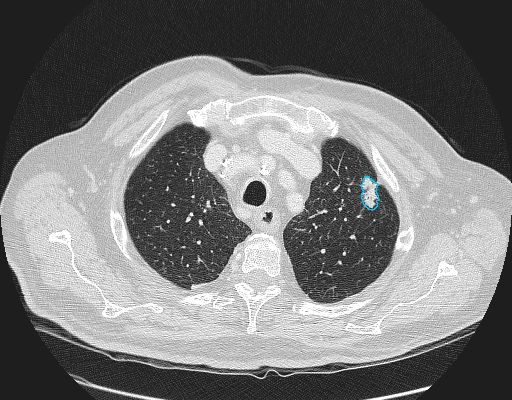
Chest CT with intravenous contrast, axial slice, lung window.
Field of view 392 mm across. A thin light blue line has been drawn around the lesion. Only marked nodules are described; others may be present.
FINDINGS: There is a solid lung nodule in the left lung, subpleural, measuring about 25 by 13 mm. It is of uniform soft-tissue density and hides the vessels within it.